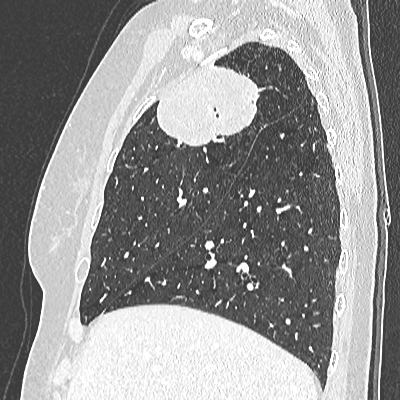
Chest CT, contrast-enhanced, sagittal reconstruction, lung window.
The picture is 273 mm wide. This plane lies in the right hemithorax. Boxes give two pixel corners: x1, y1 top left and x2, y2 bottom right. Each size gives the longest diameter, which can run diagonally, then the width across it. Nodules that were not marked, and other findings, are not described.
On this image: Solid lung mass in the right lung, about 7.2 x 4.8 cm. It lies within x1=158 y1=69 x2=258 y2=147.
Impression: Right lung: solid lung mass, 7.2 cm.